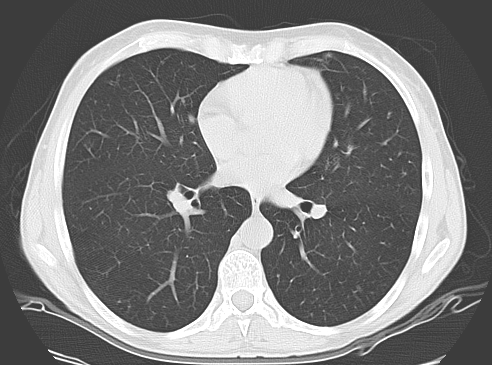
CT of the chest without contrast, axial slice, lung window (level -600, width 1600 HU).
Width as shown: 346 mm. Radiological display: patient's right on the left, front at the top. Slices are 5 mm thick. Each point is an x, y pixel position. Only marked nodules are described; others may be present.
Findings: This slice shows a nodule of about 5 by 3 mm in the left lung, anteriorly, against the costal pleura. Location on the image: (329, 55).